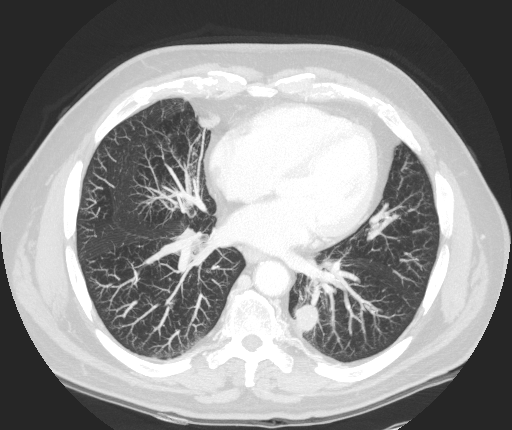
CT of the lungs, contrast-enhanced, axial maximum intensity projection, 11 mm slab, lung window settings.
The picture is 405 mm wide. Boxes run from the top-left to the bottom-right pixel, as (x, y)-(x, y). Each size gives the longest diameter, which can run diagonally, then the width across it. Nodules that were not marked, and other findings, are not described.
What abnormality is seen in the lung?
A solid nodule is seen in the left lung, posterior; it measures about 30 x 21 mm on this projection.
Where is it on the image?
Its bounding box is (294, 303)-(319, 339).